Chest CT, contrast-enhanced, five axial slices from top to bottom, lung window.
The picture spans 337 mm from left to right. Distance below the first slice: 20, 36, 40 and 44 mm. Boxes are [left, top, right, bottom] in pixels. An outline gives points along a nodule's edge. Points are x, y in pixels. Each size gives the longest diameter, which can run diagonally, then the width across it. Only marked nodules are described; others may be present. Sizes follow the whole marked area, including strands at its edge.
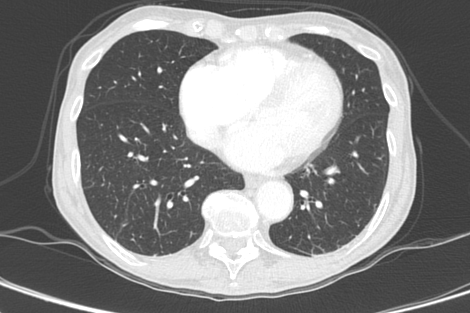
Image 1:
No nodule is recorded at this level.
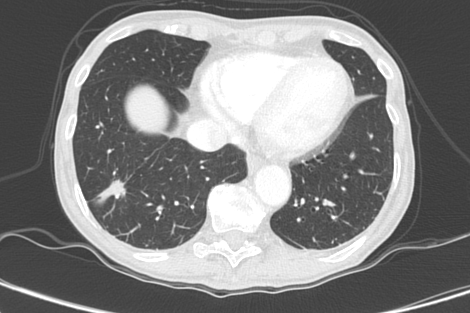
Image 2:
An irregularly shaped solid lung nodule is seen in the right lower lobe, posterior; it measures about 1.8 x 1.1 cm on this slice. It is of uniform soft-tissue density and hides the vessels within it. Its outline runs through 122,184 116,181 100,195 104,197 111,193 114,193 115,196 118,197 121,191 124,193 121,186.
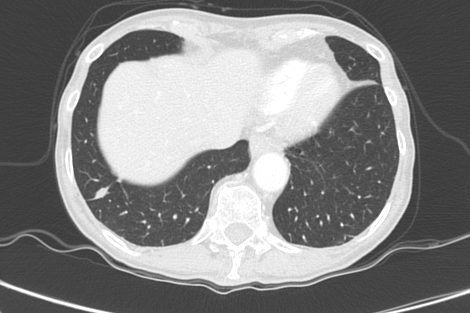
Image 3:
At this level it is about 1.0 x 0.5 cm. It lies within [96, 188, 107, 197].
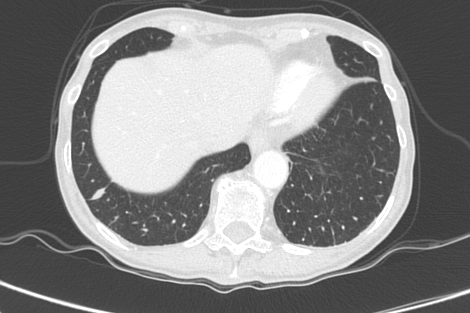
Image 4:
About 1.0 x 0.4 cm here. It lies within [93, 189, 103, 198].
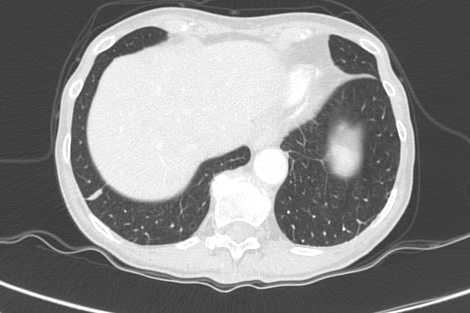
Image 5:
About 1.0 x 0.3 cm here. Its edge follows 100,190 89,198 95,197 100,192.
Impression: Solid lung nodule in the right lower lobe, up to 1.8 cm on these images.